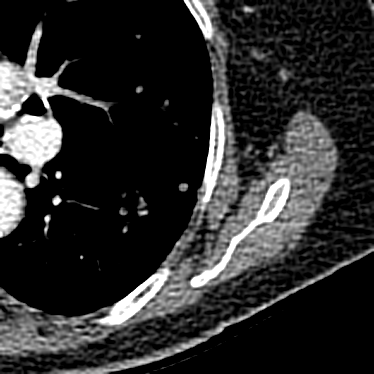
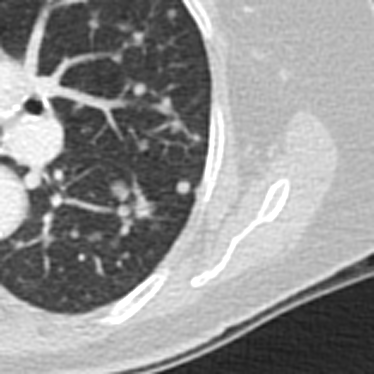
CT of the chest, axial image, magnified, shown in a soft-tissue window and a lung window.
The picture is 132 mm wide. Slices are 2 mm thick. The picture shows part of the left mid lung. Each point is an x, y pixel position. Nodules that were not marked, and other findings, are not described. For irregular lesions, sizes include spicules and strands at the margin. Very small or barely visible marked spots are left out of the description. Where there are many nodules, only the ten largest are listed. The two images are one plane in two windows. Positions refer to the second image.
This slice shows many nodules. (1) Pulmonary nodule, 0.5 x 0.3 cm, in the left lung, at (97, 237). (2) 0.4 x 0.3 cm pulmonary nodule in the left lung, surrounded by aerated lung, at (118, 58). (3) Solid pulmonary nodule, 0.7 x 0.6 cm, in the left mid lung, subpleural, at (120, 190). (4) 1.1 x 0.6 cm irregular nodule or cluster of touching nodules in the mid zone of the left lung, subpleural, at (125, 212). (5) 0.5 x 0.4 cm pulmonary nodule in the left lung, away from the chest wall, at (139, 37). (6) 0.6 x 0.5 cm pulmonary nodule in the left lung, at (140, 90). (7) Irregular nodule or cluster of touching nodules, 1.6 x 0.8 cm, in the mid zone of the left lung, subpleural, at (144, 208). (8) Pulmonary nodule, 0.4 x 0.4 cm, in the left lung, at (145, 145). (9) 2.1 x 1.0 cm cluster of touching nodules or irregular nodule in the left lung, at (164, 106). (10) 0.5 x 0.5 cm pulmonary nodule in the left lung, at (184, 188).